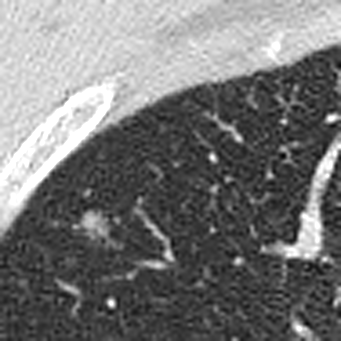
CT of the lungs, targeted transverse slice, lung window.
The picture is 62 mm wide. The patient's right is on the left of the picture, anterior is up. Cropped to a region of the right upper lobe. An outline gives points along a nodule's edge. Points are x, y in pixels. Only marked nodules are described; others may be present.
Findings: There is a solid lung nodule in the right upper lobe, measuring about 0.7 x 0.5 cm. Its outline runs through 85,211 80,226 92,238 110,237 108,215.